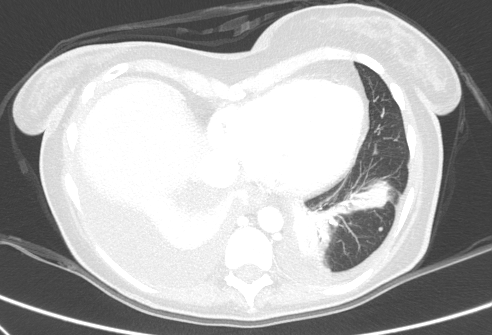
Chest CT, 9 mm axial MIP, lung window.
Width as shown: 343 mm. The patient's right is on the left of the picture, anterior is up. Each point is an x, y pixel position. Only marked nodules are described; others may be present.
A nodule is seen in the left basal lung, posterior; it measures about 4 mm on this projection. Location on the image: (381, 229).